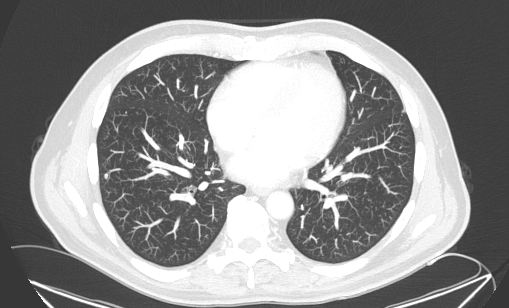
Chest CT, 9 mm axial MIP, lung window settings.
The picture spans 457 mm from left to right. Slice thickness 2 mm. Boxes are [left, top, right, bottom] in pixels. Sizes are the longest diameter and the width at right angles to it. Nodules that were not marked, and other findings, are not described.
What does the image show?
Lung nodule in the right lung, about 7 mm.
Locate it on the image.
Location on the image: [103, 173, 109, 180].